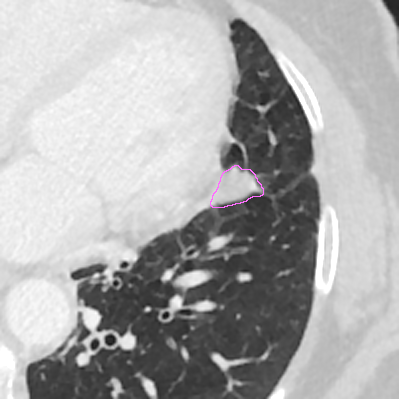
CT of the lungs, enlarged transverse slice, lung window (level -450, width 1500 HU).
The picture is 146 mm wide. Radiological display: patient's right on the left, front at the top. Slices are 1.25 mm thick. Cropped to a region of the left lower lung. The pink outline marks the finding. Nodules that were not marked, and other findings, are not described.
A solid nodule is seen in the left lower lung; it measures about 1.9 x 1.2 cm on this slice.